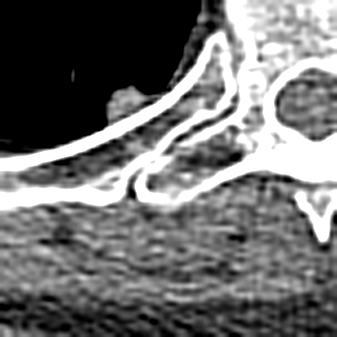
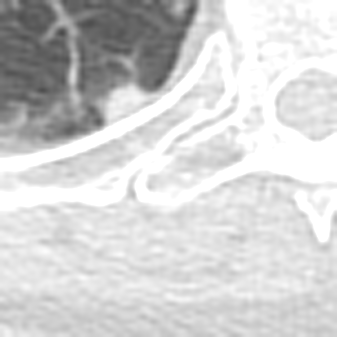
Thoracic CT, magnified axial slice, shown in a soft-tissue window and a lung window.
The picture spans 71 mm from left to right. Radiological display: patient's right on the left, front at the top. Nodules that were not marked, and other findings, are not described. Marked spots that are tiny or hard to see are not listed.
On this image: This slice shows a solid nodule of about 1.1 x 0.5 cm in the lung. It is dense throughout, with no ground-glass part.
IMPRESSION: Solid nodule in the lung, 1.1 cm.